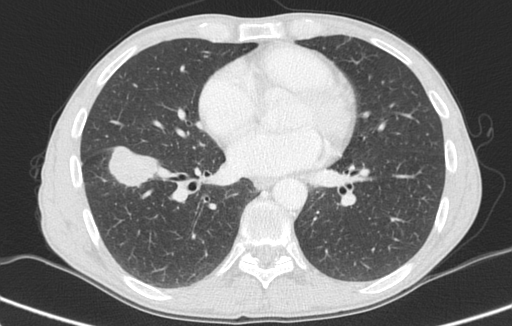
Thoracic CT, series of four axial images, cranial to caudal, lung window.
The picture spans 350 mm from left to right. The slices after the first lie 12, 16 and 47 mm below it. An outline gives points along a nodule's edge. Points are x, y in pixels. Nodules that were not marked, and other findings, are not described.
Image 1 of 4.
Solid lung mass in the right lung, away from the chest wall, about 35 by 31 mm. It is dense throughout, with no ground-glass part. Its edge follows 114,147 108,165 108,171 113,178 120,184 129,187 135,187 145,182 149,178 152,178 156,173 156,159 147,155 142,155 133,152 125,146.
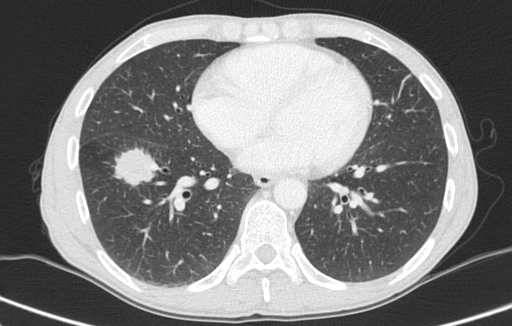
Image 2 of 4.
The lung mass measures about 31 by 27 mm here. Its edge follows 143,148 136,147 121,152 118,158 115,157 114,176 131,187 139,185 142,181 150,181 155,176 154,172 158,169 150,156 145,154.
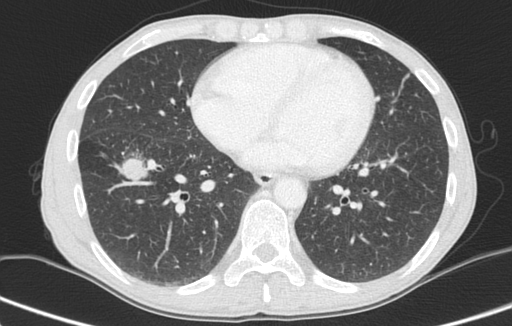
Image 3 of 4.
The lung mass measures about 20 by 15 mm here. It is larger on the slices above. Outline: 122,164 120,170 129,179 133,181 144,179 147,176 147,170 142,166 142,163 138,160 131,158.
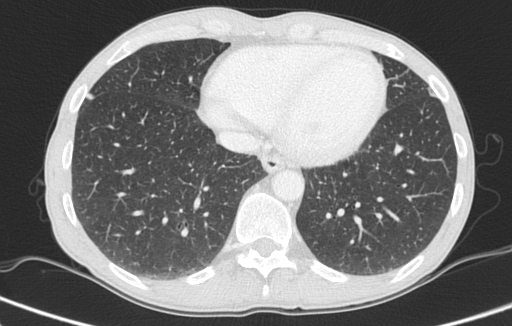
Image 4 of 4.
No nodule is recorded at this level.
Impression: Solid lung mass in the right lung, up to 35 mm on these images.